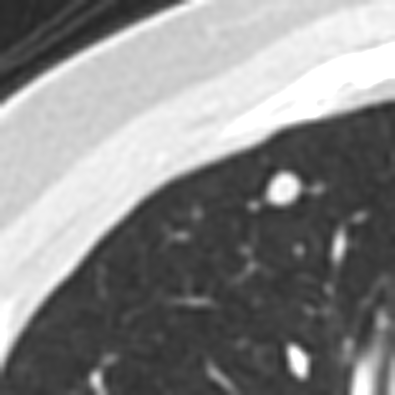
Chest CT, magnified transverse slice, lung window settings.
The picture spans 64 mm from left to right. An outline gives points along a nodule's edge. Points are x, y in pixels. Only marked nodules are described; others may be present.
Findings: This slice shows a nodule of about 0.7 x 0.6 cm in the lung, peripheral. Its edge follows 302,179 294,172 280,173 264,189 264,204 296,206 303,198.
Conclusion: 0.7 cm nodule in the lung.